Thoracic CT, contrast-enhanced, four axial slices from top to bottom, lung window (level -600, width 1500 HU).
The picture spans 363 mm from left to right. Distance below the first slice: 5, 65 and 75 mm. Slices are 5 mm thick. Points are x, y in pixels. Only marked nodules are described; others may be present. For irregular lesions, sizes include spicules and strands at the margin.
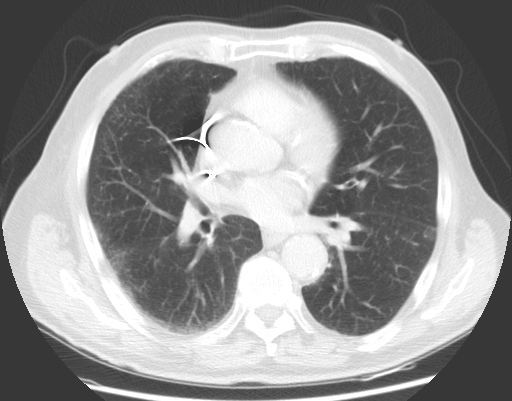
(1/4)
No nodule is recorded at this level.
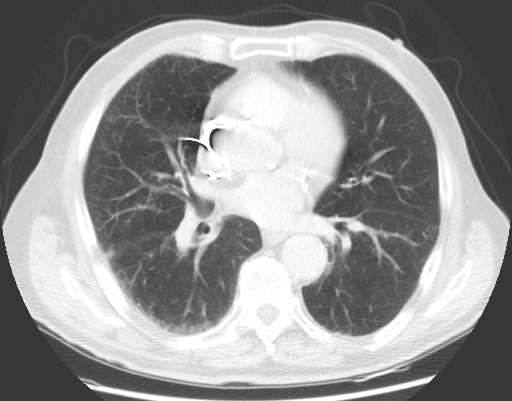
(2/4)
No marked nodule on this slice.
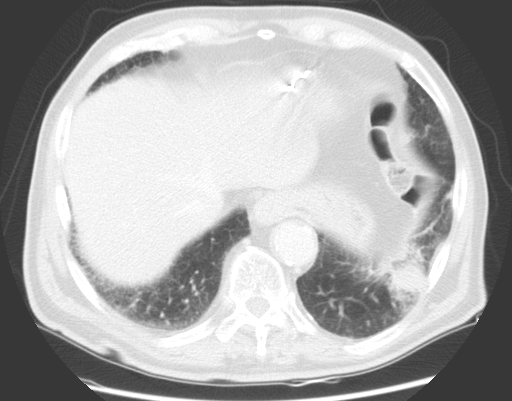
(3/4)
There is a mass in the basal zone of the left lung, posterior, measuring about 4.8 x 3.6 cm. Position: (406, 279).
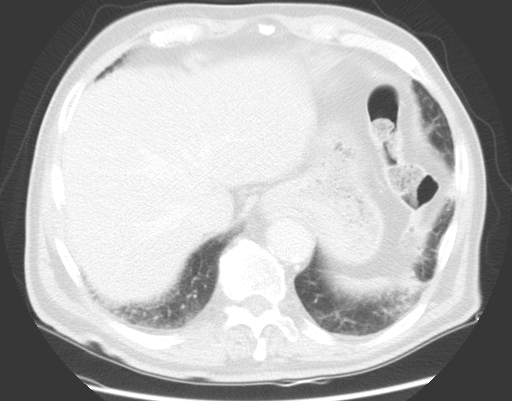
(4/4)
Mass in the basal zone of the left lung, posteriorly, about 4.3 x 1.9 cm. Position: (415, 287).
Impression: Mass in the left basal lung, up to 4.8 cm on these images.